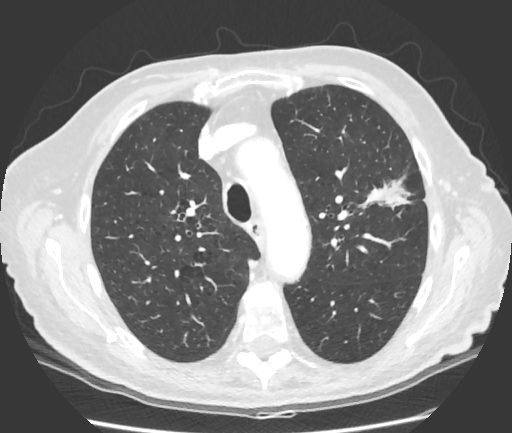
CT of the lungs, contrast-enhanced, axial slice, lung window settings.
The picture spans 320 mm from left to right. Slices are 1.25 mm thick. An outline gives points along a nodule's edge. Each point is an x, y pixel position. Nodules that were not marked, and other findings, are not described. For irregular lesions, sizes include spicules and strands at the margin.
This slice shows a lobulated or irregular solid nodule of about 2.7 x 1.5 cm in the upper zone of the left lung. Its edge follows (408, 202) (394, 193) (402, 189) (397, 187) (398, 181) (388, 190) (385, 185) (382, 190) (374, 189) (365, 204) (374, 199) (385, 199) (388, 203) (395, 201) (395, 204).